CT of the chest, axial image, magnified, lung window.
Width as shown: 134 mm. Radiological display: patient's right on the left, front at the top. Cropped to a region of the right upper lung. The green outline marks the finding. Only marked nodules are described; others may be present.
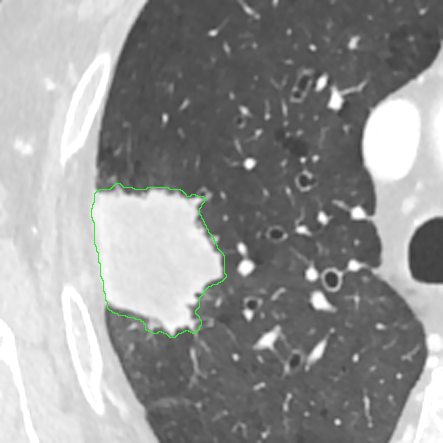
{"findings": "There is a solid lung mass in the upper zone of the right lung, abutting the pleura, measuring about 5.1 x 4.2 cm.", "impression": "Solid lung mass in the upper zone of the right lung, 5.1 cm."}